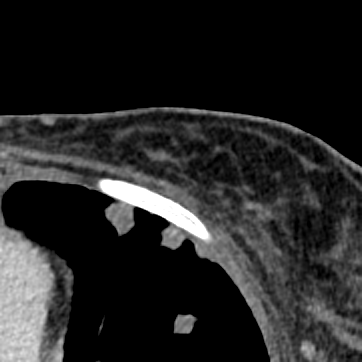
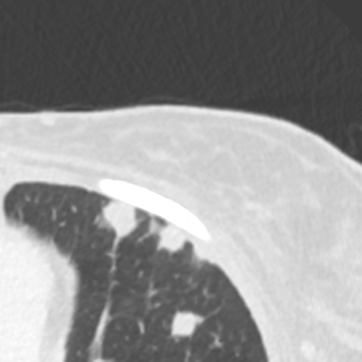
Chest CT, targeted axial image, mediastinal window, then lung window.
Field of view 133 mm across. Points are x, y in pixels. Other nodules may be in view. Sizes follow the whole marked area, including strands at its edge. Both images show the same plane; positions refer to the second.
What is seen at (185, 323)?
Oval nodule in the lung, away from the chest wall, about 1.4 x 1.0 cm.
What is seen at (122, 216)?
Solid nodule in the lung, against the costal pleura, about 1.6 x 1.2 cm. It is of uniform soft-tissue density and hides the vessels within it. On the soft-tissue window it remains visible, about 20 HU.
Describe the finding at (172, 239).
Cluster of touching nodules or irregular nodule in the lung, abutting the pleura, about 2.6 x 1.2 cm. On the soft-tissue window it remains visible, about 20 HU.